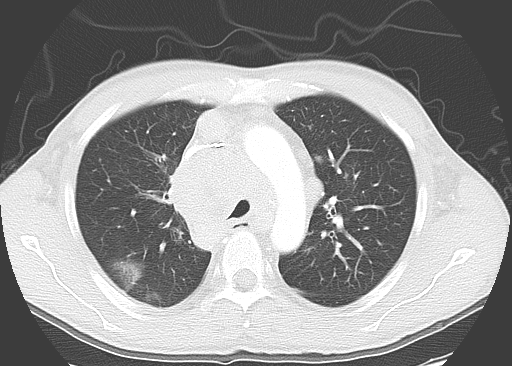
CT of the chest with intravenous contrast, transverse slice, lung window settings.
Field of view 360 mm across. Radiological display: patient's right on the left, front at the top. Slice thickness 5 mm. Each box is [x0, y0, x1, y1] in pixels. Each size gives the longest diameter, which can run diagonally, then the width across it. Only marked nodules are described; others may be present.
Findings: A solid nodule is seen in the left lung; it measures about 0.6 x 0.5 cm on this slice. Its bounding box is [315, 156, 322, 163].
IMPRESSION: Left lung: solid nodule, 0.6 cm in average diameter.